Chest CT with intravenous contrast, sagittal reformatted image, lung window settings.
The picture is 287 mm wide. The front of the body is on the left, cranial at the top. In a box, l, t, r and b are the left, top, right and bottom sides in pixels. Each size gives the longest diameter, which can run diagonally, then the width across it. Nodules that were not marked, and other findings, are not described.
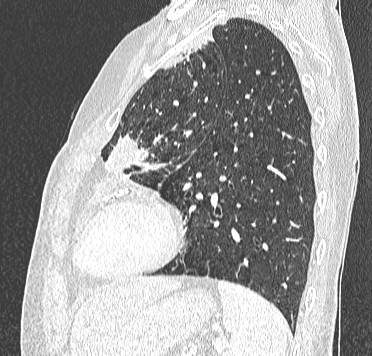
- Findings: This plane shows a solid mass of about 27 x 24 mm in the lung, anterior.
- Appearance: It is of uniform soft-tissue density and hides the vessels within it.
- Position: It lies within l=109, t=138, r=142, b=171.